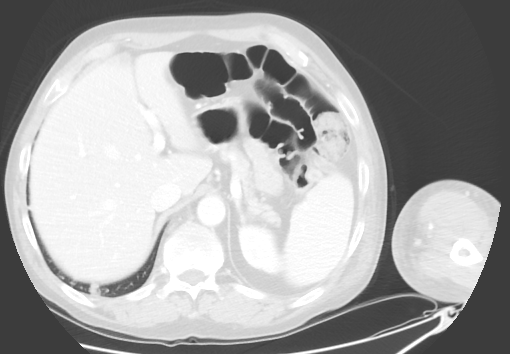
CT of the chest with intravenous contrast, axial image, lung window settings.
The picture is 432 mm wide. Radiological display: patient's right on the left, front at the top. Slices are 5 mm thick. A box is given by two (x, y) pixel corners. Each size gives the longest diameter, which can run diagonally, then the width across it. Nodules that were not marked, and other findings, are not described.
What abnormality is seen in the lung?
A solid nodule is seen in the right lung, in contact with the chest wall pleura; it measures about 12 x 10 mm on this slice.
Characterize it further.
It is dense throughout, with no ground-glass part.
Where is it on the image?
It lies within (89, 285)-(101, 295).